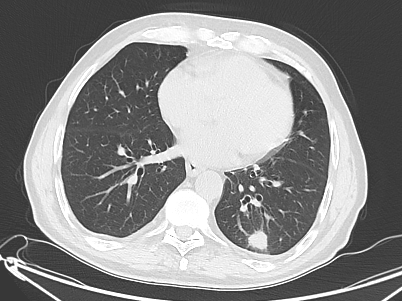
CT of the chest, axial slice, lung window settings.
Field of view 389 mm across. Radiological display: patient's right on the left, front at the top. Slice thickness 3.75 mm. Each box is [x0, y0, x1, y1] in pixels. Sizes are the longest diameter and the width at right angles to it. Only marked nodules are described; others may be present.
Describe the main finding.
Solid nodule in the left lower lung, posterior, about 21 x 19 mm.
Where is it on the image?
It lies within [247, 231, 268, 250].